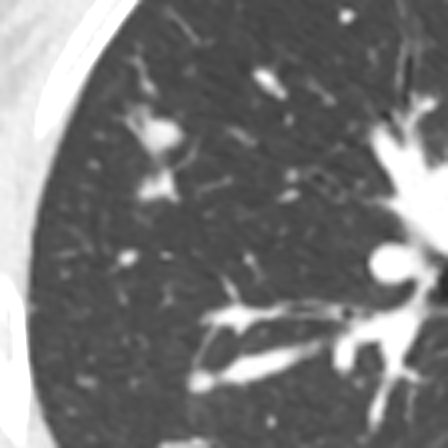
Thoracic CT, axial image, magnified, lung window.
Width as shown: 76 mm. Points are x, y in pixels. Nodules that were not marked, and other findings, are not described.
On this image: Three nodules are seen on this slice. (1) 8 by 4 mm solid nodule, at (165, 184). (2) Solid nodule, 6 mm, at (165, 139). (3) Nodule, 4 mm, away from the chest wall, at (199, 381).
Summary: Three pulmonary nodules, the largest 8 mm on this slice.